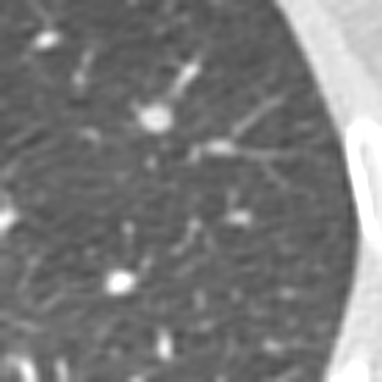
CT of the lungs, magnified axial image, lung window settings.
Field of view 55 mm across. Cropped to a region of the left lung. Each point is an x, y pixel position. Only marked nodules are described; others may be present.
- Findings: A pulmonary nodule is seen in the left lung, surrounded by aerated lung; it measures about 6 by 4 mm on this slice.
- Position: It lies at (157, 123).
- Impression: Pulmonary nodule in the left lung, mean diameter 5 mm.